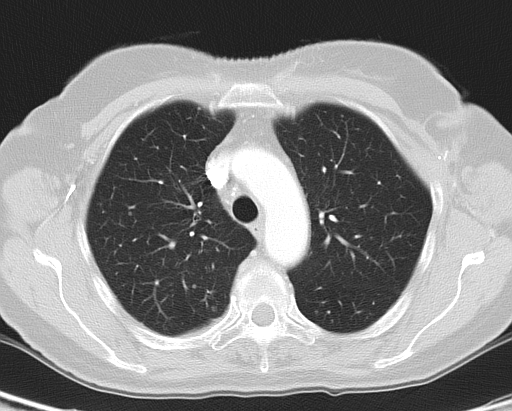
CT of the chest, axial slice through the upper lungs, lung window settings.
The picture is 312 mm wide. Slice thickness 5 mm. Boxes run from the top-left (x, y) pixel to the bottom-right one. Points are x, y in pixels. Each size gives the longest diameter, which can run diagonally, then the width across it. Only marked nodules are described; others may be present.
- Findings: Three nodules are seen on this slice. (1) 3 mm nodule in the upper zone of the right lung, away from the chest wall, at (130, 214). (2) 2 mm nodule in the right upper zone, posterior, away from the chest wall, at (194, 285). (3) 5 mm nodule in the right upper lung, posteriorly, within (210, 305) to (217, 311).
- Impression: Multiple pulmonary nodules in the right lung, up to 5 mm here.